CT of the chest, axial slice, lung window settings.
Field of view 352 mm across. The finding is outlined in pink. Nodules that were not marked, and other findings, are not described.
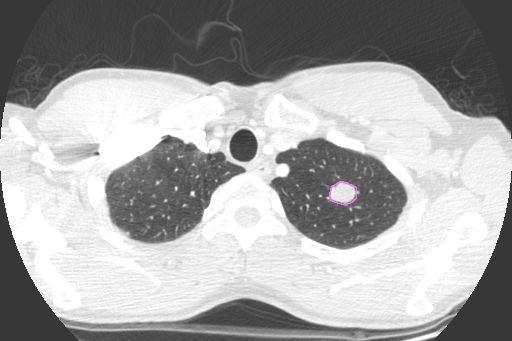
There is a solid nodule in the left upper lobe, away from the chest wall, measuring about 1.8 x 1.6 cm. It is of uniform soft-tissue density and hides the vessels within it.